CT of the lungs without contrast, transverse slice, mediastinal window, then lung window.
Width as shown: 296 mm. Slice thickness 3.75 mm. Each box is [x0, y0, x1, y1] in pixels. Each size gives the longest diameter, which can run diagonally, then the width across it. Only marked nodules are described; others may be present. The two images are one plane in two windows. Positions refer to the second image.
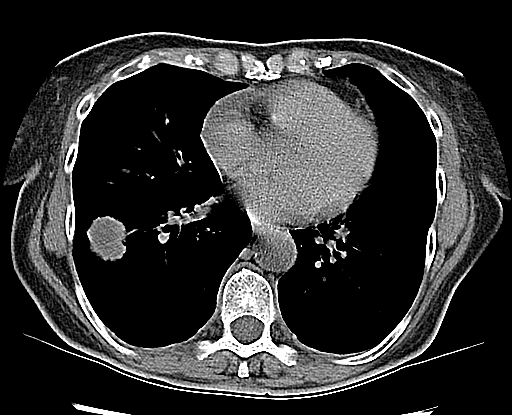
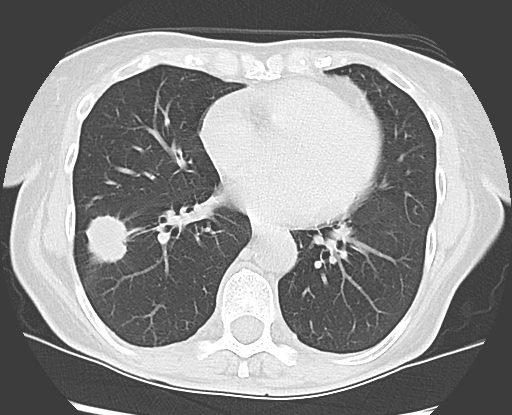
There is a solid lung mass in the right lower lobe, close to the pleura, measuring about 28 x 25 mm. It is of soft-tissue attenuation, about 20 HU. Location on the image: [86, 217, 126, 263].